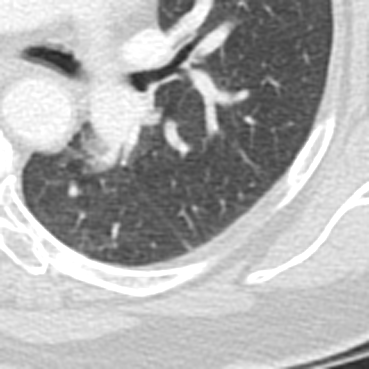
Chest CT, magnified axial slice, lung window settings.
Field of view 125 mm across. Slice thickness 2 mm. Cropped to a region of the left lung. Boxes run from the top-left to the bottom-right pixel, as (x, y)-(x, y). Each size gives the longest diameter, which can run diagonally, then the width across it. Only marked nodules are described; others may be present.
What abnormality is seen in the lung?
There is a solid nodule in the left lung, measuring about 16 by 14 mm.
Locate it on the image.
Its bounding box is (80, 132)-(117, 174).